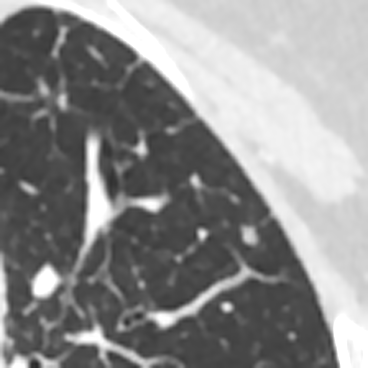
Chest CT, enlarged transverse slice, lung window settings.
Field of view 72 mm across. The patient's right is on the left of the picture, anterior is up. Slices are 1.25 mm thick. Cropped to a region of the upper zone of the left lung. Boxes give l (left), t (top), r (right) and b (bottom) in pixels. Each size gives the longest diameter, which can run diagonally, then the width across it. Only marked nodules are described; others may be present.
On this image: This slice shows a nodule of about 0.4 x 0.4 cm in the left upper zone. It lies within l=243, t=227, r=259, b=245.